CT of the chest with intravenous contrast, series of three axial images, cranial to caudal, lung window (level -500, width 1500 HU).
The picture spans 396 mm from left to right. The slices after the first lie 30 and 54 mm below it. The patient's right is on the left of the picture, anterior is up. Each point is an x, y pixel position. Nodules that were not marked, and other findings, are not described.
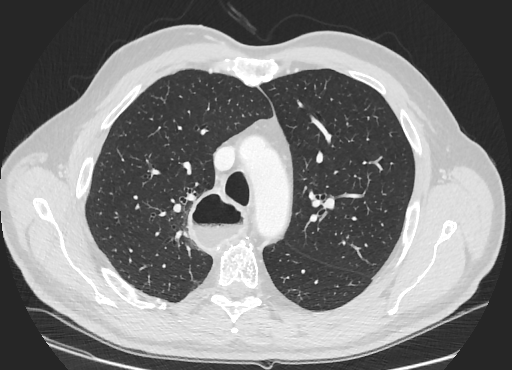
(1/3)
No nodule is recorded at this level.
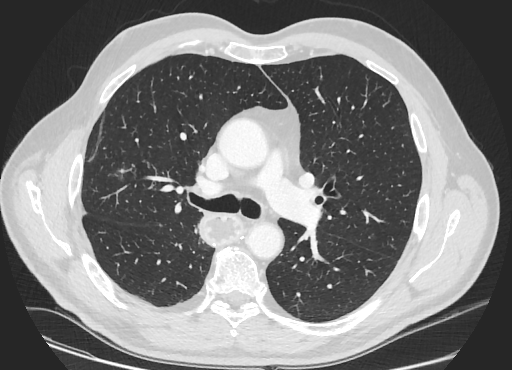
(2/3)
A lung nodule is seen in the right lung; it measures about 1.1 x 0.4 cm on this slice. Location on the image: (123, 171).
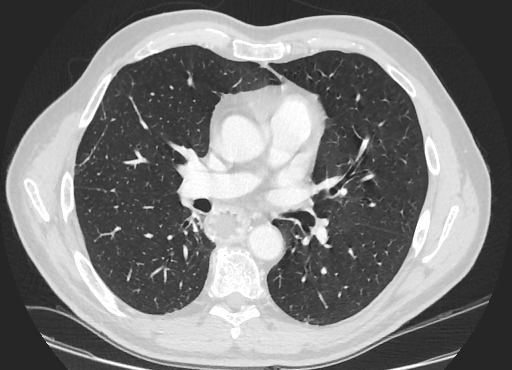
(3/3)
No marked nodule on this slice.
Conclusion: Lung nodule in the right lung, up to 1.1 cm on these images.